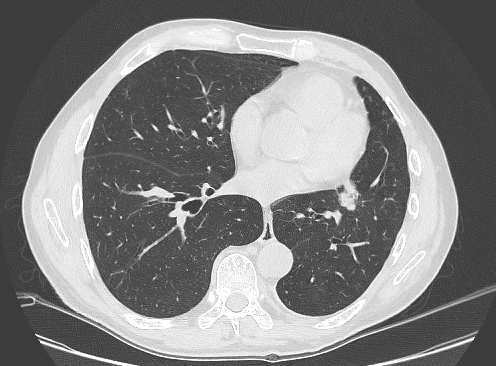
CT of the chest, non-contrast, four axial slices from top to bottom, lung window (level -600, width 1600 HU).
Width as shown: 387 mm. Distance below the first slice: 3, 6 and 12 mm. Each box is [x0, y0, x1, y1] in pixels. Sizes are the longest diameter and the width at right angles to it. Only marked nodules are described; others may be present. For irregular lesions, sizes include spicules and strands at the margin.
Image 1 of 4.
A solid nodule is seen in the left lower lobe; it measures about 22 x 17 mm on this slice. Location on the image: [339, 182, 360, 210].
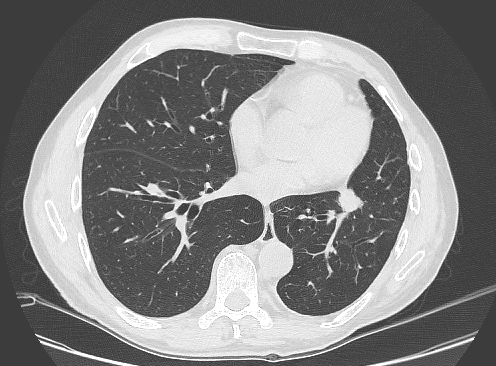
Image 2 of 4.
About 23 x 18 mm here. Position: [339, 185, 364, 212].
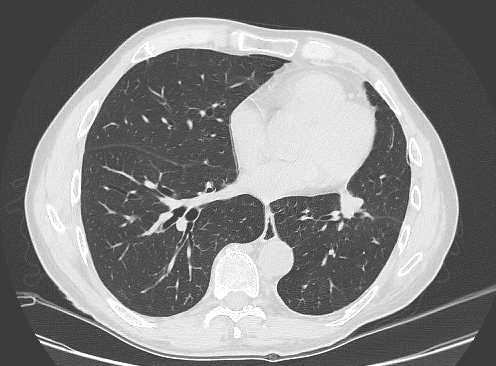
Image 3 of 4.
The nodule measures about 23 x 20 mm here. Its bounding box is [341, 191, 364, 219].
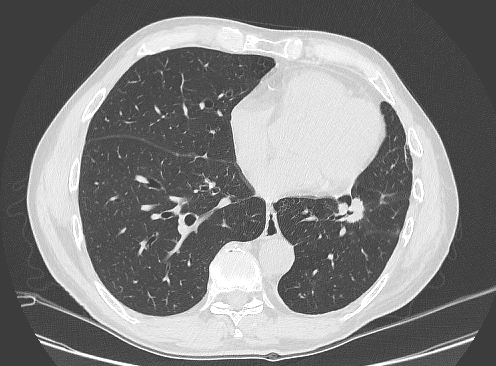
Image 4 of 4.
At this level it is about 27 x 21 mm. It lies within [339, 189, 364, 222].
IMPRESSION: Solid nodule in the left lower lobe, up to 27 mm on these images.